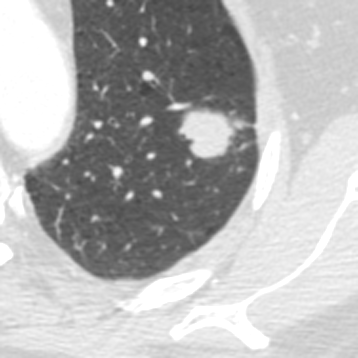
CT of the chest, four magnified axial slices from top to bottom, lung window settings.
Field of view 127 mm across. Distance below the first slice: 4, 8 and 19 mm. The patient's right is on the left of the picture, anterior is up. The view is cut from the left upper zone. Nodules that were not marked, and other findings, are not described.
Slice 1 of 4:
This slice shows a solid lung mass of about 18 x 15 mm in the left upper zone. It is larger on the slices below.
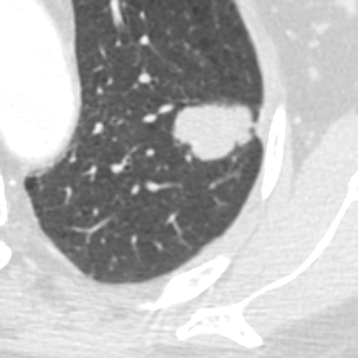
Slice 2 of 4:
There is a solid lung mass in the upper zone of the left lung, measuring about 27 x 19 mm.
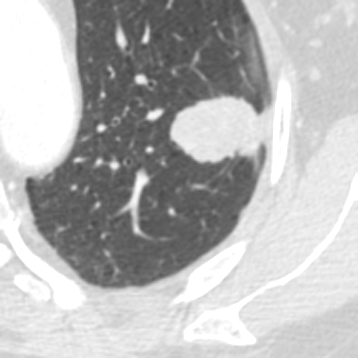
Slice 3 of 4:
Solid lung mass in the left upper zone, about 36 x 22 mm.
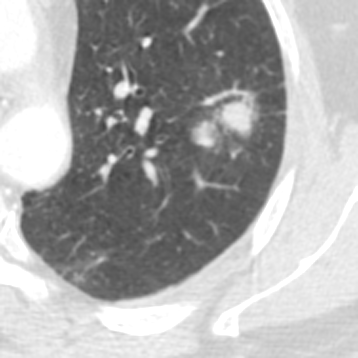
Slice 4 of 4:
This slice shows a solid lung mass of about 12 x 11 mm in the left upper lung. This slice passes near its lower edge.
Summary: Solid lung mass in the upper zone of the left lung, up to 36 mm on these images.